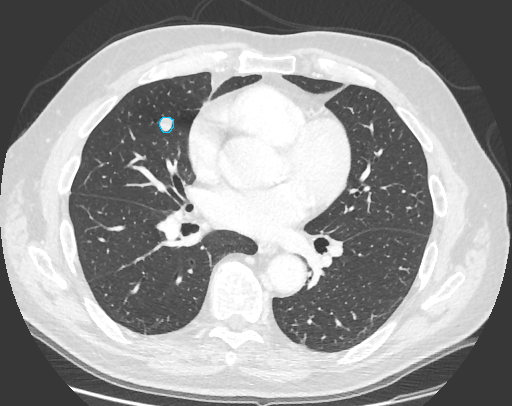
CT of the chest with intravenous contrast, axial slice, lung window.
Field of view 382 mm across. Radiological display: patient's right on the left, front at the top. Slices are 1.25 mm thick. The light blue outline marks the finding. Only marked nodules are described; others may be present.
- Findings: A rounded solid nodule is seen in the right mid lung, anterior, away from the chest wall; it measures about 1.1 x 1.0 cm on this slice.
- Appearance: It is dense throughout, with no ground-glass part.
- Impression: Mid zone of the right lung: solid nodule, 1.1 cm.